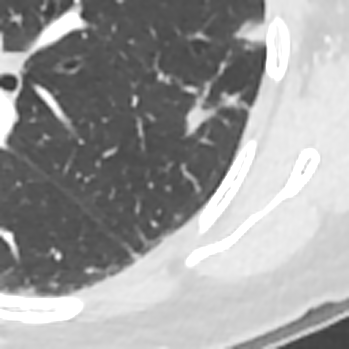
Chest CT, magnified transverse slice, lung window (level -600, width 1600 HU).
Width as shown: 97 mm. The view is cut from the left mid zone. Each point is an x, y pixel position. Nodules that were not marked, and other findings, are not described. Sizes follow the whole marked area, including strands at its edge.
- Findings: Two nodules are seen on this slice. (1) 19 by 7 mm nodule in the mid zone of the left lung, at (201, 116). (2) Solid nodule, 9 by 7 mm, in the left lung, at (254, 33).
- Impression: Two pulmonary nodules, the largest 19 mm on this slice.